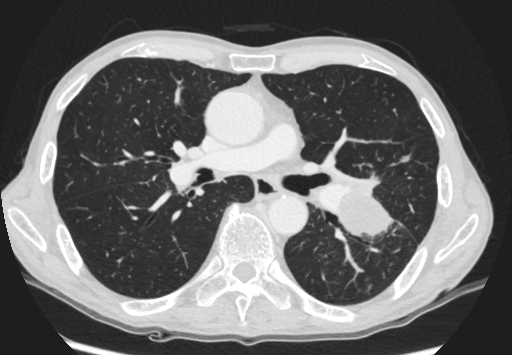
CT of the lungs with intravenous contrast, four axial slices from top to bottom, lung window.
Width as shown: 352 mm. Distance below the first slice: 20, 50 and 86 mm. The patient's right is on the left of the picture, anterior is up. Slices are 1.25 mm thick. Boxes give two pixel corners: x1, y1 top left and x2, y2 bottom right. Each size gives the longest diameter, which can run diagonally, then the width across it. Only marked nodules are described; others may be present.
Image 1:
Solid lung mass in the left mid zone, about 45 x 40 mm. It is larger on the slices below. It lies within x1=336 y1=174 x2=394 y2=236.
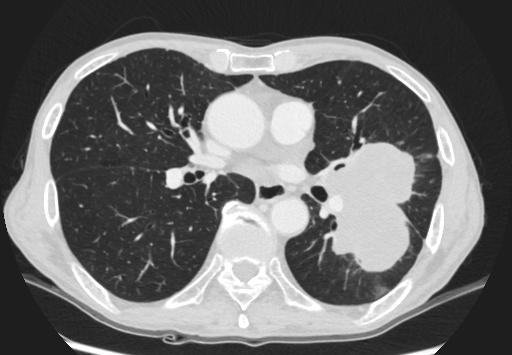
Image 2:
It measures about 90 x 69 mm on this slice. It is of uniform soft-tissue density and hides the vessels within it. Position: x1=316 y1=144 x2=414 y2=273.
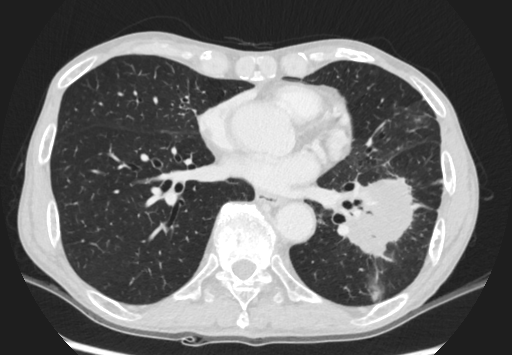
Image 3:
About 60 x 43 mm here. It is larger on the slices above. Position: x1=345 y1=177 x2=413 y2=257.
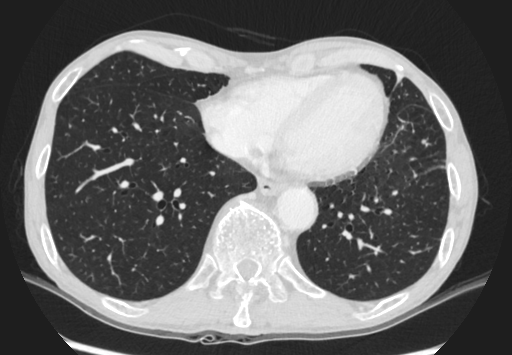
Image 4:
No nodule is marked on this slice.
Summary: Solid lung mass in the mid zone of the left lung, up to 90 mm on these images.